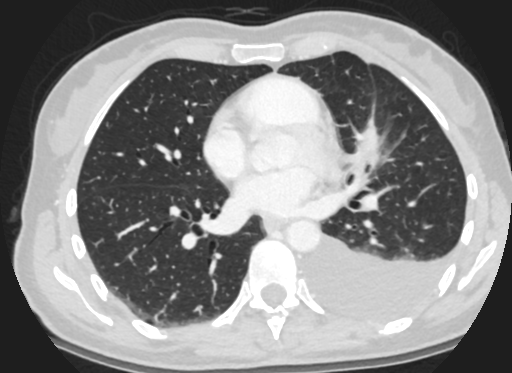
Thoracic CT with intravenous contrast, an overview slice, then enlarged views.
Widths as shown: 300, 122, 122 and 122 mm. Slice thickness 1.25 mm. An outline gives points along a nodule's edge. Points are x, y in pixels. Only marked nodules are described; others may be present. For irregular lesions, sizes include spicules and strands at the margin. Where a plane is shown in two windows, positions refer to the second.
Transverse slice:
There is an irregularly shaped solid mass in the left lung, measuring about 33 x 26 mm. Its edge follows 372,114 363,131 353,128 355,149 364,164 370,164 375,170 391,161 390,156 397,145 387,144 389,129 380,134.
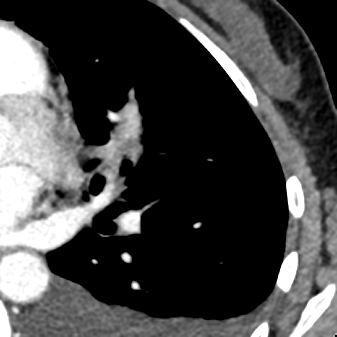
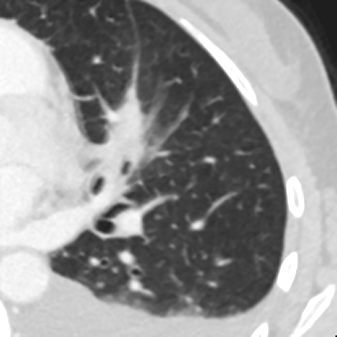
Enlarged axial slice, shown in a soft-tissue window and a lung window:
About 33 x 26 mm here. On the soft-tissue window it remains visible, about 70 HU. Outline: 133,80 118,107 113,109 103,103 105,136 115,146 120,161 130,161 137,171 164,156 163,147 173,130 158,128 156,119 161,104 145,111.
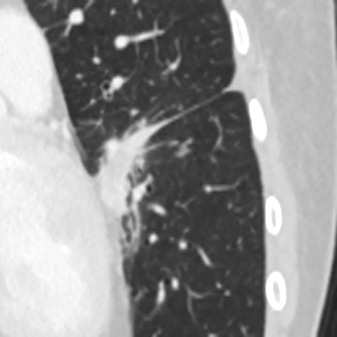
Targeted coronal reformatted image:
It measures about 50 x 19 mm on this plane. Outline: 168,119 151,127 140,125 114,148 112,157 101,160 97,178 117,248 125,239 123,217 134,211 127,202 127,174 145,153 149,137.
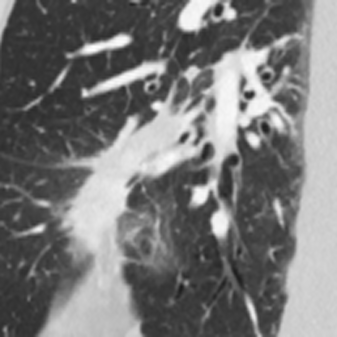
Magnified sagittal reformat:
The mass measures about 52 x 33 mm here. Its edge follows 174,138 128,135 118,146 100,149 96,157 73,161 86,177 63,219 71,221 78,245 119,247 118,216 128,204 129,180 160,145 174,145.
Summary: Solid mass in the left lung. It measures 33 x 26 mm on its widest slice and 70 mm from top to bottom, volume about 14 mL. A lung mass over 3 cm is treated as cancer until proven otherwise and usually needs PET/CT and tissue sampling.